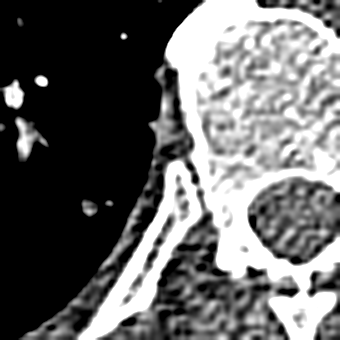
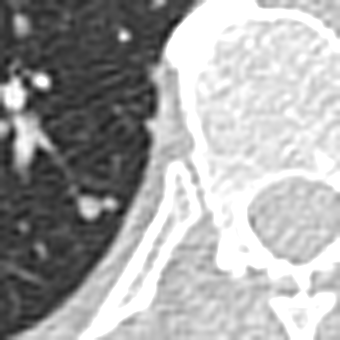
Thoracic CT, axial image, magnified, mediastinal window, then lung window.
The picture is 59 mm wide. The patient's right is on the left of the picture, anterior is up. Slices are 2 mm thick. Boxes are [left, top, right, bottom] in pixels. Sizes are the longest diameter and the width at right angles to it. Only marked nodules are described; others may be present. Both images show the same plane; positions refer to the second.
Description: There is a nodule in the lung, measuring about 0.7 x 0.4 cm. It lies within [80, 195, 122, 219].
Conclusion: Nodule in the lung, mean diameter 0.6 cm.